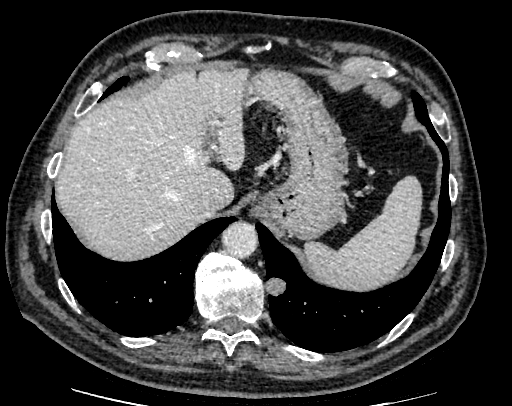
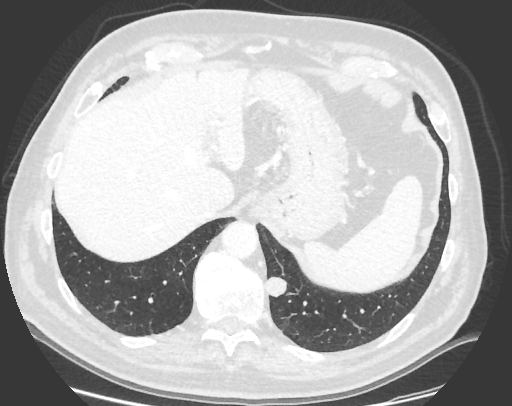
Chest CT with intravenous contrast, transverse slice, shown in a soft-tissue window and a lung window.
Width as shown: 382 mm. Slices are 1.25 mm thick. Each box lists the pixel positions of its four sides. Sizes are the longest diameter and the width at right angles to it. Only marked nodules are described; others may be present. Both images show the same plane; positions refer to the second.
Findings: There is a round solid nodule in the left lower lobe, posteriorly, measuring about 16 x 16 mm. It is dense throughout, with no ground-glass part. It is of soft-tissue attenuation, about 50 HU. Location on the image: left=267, top=278, right=286, bottom=297.
Conclusion: Left lower lobe: solid nodule, 16 mm.